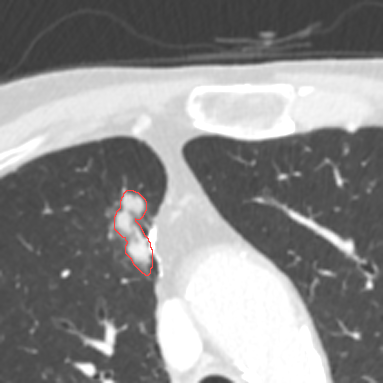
Chest CT, magnified axial image, lung window settings.
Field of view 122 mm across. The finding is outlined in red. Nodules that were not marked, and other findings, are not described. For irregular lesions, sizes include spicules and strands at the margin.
- Findings: This slice shows a solid nodule of about 27 by 11 mm in the lung, abutting the mediastinal or hilar structures.